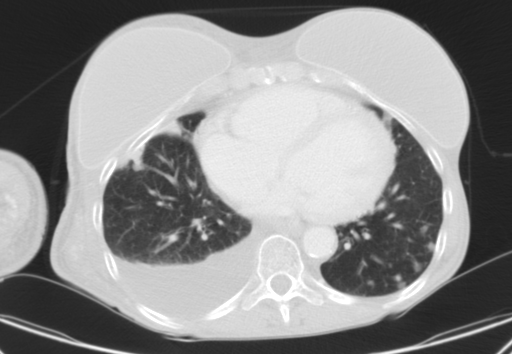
CT of the lungs, axial slice, lung window settings.
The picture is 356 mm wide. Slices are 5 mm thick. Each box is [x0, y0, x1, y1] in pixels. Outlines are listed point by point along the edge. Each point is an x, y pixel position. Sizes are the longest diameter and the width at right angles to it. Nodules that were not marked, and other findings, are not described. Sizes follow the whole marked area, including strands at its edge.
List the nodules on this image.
This slice shows at least nine lesions. (1) 54 by 17 mm elongated opacity in the right lower lung, anteriorly, outline 179,121 176,119 142,141 119,164 118,168 132,162 132,171 137,172 143,170 143,156 147,143 151,138 162,134 181,138. (2) 6 by 4 mm nodule in the lower zone of the left lung, posterior, close to the pleura, within [366, 280, 373, 285]. (3) Nodule, 3 mm, in the left lower zone, posterior, close to the pleura, at (386, 284). (4) Nodule, 4 mm, in the lower zone of the left lung, posteriorly, away from the chest wall, at (390, 265). (5) Nodule, 4 mm, in the lower zone of the left lung, anteriorly, close to the pleura, at (398, 135). (6) 11 by 10 mm nodule in the left lower lung, posteriorly, in contact with the chest wall pleura, outline 397,274 392,279 397,284 397,288 402,288 406,285 399,274. (7) 10 by 8 mm nodule in the lower zone of the left lung, posteriorly, in contact with the chest wall pleura, within [414, 260, 423, 273]. (8) 11 by 6 mm nodule in the lower zone of the left lung, subpleural, within [419, 224, 428, 238]. (9) 8 by 6 mm nodule in the lower zone of the left lung, posteriorly, abutting the pleura, within [427, 241, 435, 251].